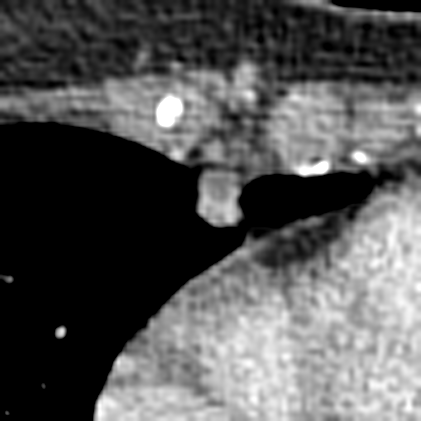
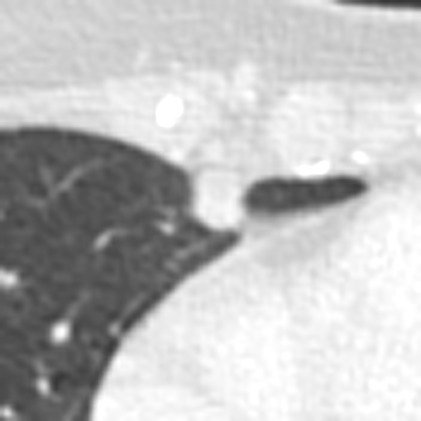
Thoracic CT, targeted axial slice, mediastinal window, then lung window.
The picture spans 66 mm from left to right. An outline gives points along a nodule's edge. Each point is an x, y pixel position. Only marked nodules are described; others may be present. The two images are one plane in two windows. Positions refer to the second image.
Findings: Solid nodule in the lung, about 12 by 10 mm. It is of uniform soft-tissue density and hides the vessels within it. Its edge follows 193,168 191,200 197,213 220,229 243,227 253,213 252,179 228,167.
Summary: 12 mm solid nodule in the lung.